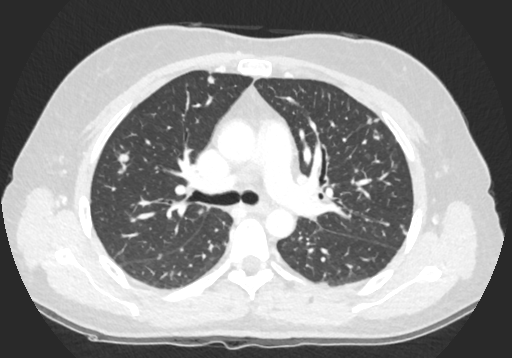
Thoracic CT, contrast-enhanced, an overview slice, then enlarged views.
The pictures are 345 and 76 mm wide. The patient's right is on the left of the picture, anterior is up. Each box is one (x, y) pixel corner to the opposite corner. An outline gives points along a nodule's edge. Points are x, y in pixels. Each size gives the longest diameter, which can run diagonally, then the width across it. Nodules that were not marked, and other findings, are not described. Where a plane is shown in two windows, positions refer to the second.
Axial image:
At least eight nodules are seen on this slice. (1) Irregular nodule or cluster of touching nodules, 15 x 7 mm, in the right lung, within (118, 153) to (129, 173). (2) Nodule, 4 x 2 mm, in the right lung, posteriorly, away from the chest wall, at (160, 257). (3) Nodule, 3 mm, in the right lung, posteriorly, surrounded by aerated lung, at (181, 250). (4) 5 x 3 mm nodule in the right lung, away from the chest wall, at (201, 210). (5) 7 mm nodule in the right lung, anteriorly, subpleural, within (207, 75) to (215, 84). (6) 8 x 5 mm cluster of touching nodules or irregular nodule in the left lung, anterior, within (366, 117) to (377, 124). (7) 5 mm nodule in the left lung, anterior, subpleural, within (373, 134) to (379, 140). (8) 7 x 4 mm cluster of touching nodules or irregular nodule in the left lung, posteriorly, against the costal pleura, within (400, 224) to (406, 233).
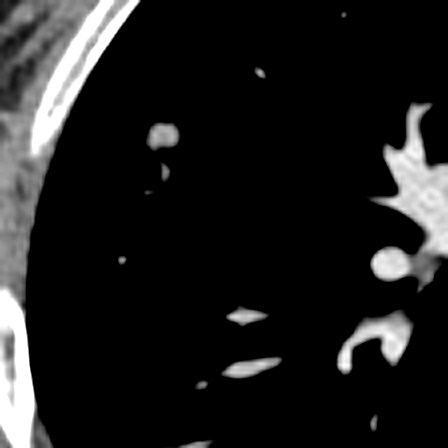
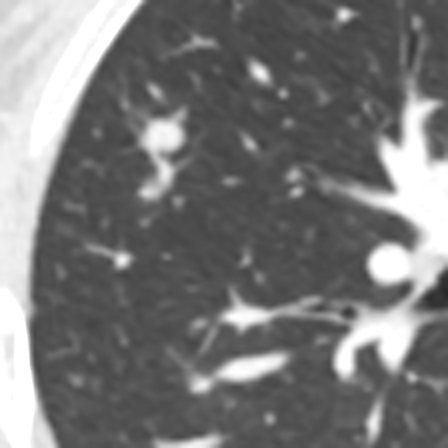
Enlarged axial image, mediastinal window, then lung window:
Irregular nodule or cluster of touching nodules in the lung, about 15 x 7 mm. Its outline runs through 173,116 154,120 144,138 144,149 152,154 152,173 140,190 142,199 167,193 171,166 165,157 187,149 187,130.
Summary: Multiple pulmonary nodules in both lungs.